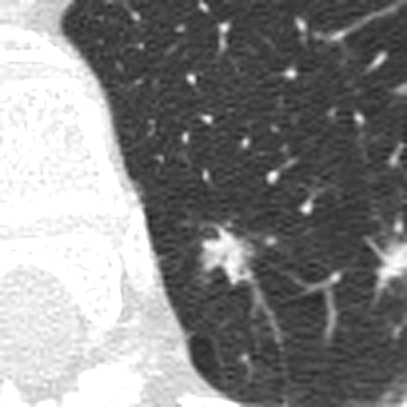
CT of the chest, three enlarged axial slices from top to bottom, lung window (level -550, width 1400 HU).
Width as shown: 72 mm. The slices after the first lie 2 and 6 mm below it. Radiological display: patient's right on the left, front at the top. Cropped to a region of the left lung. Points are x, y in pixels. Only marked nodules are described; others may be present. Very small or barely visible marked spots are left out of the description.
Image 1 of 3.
Solid pulmonary nodule in the left lung, surrounded by aerated lung, about 11 by 10 mm.
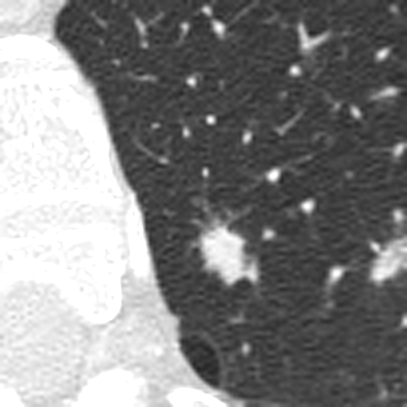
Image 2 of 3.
Solid pulmonary nodule in the left lung, surrounded by aerated lung, about 13 by 8 mm. It is of uniform soft-tissue density and hides the vessels within it.
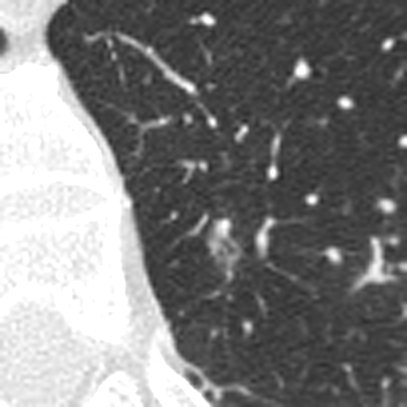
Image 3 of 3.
This slice shows two pulmonary nodules. (1) Solid pulmonary nodule, 10 by 7 mm, in the left lung, at (221, 243). (2) 9 by 6 mm solid pulmonary nodule in the left lung, at (376, 274).
IMPRESSION: Two nodules are seen on these slices in the left lung.